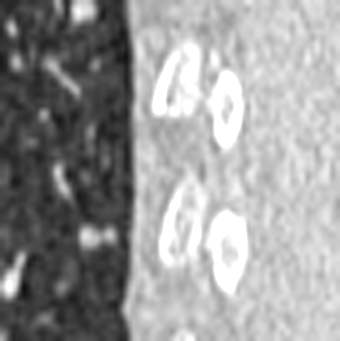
Chest CT, coronal reformatted image, magnified, lung window settings.
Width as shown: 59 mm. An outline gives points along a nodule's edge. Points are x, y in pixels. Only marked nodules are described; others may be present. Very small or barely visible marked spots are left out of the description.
Lung nodule, about 0.7 x 0.5 cm. Its outline runs through 79,229 83,247 111,248 120,240 120,230 113,225.